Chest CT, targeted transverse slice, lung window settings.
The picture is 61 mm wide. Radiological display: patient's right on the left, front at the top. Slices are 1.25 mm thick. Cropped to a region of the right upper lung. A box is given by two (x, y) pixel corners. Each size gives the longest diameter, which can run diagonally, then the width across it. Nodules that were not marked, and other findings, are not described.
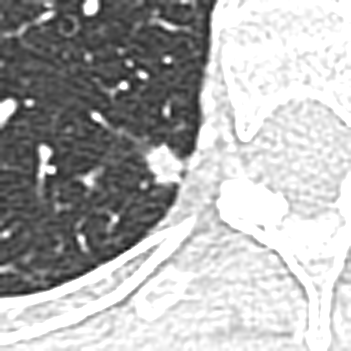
Findings: A solid nodule is seen in the right upper zone; it measures about 8 by 6 mm on this slice. It is of uniform soft-tissue density and hides the vessels within it. It lies within (148, 145)-(184, 187).
Summary: Upper zone of the right lung: solid nodule, 7 mm in average diameter.